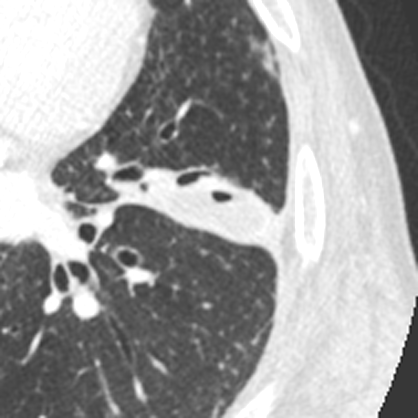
CT of the chest, magnified axial slice, lung window settings.
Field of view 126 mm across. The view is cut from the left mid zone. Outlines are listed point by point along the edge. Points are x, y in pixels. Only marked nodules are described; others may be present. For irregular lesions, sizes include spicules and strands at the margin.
- Findings: Solid mass in the mid zone of the left lung, about 56 x 21 mm.
- Position: Its outline runs through 113,184 118,202 142,202 188,225 259,242 280,267 286,207 272,214 215,177 180,188 163,170 146,171 147,192.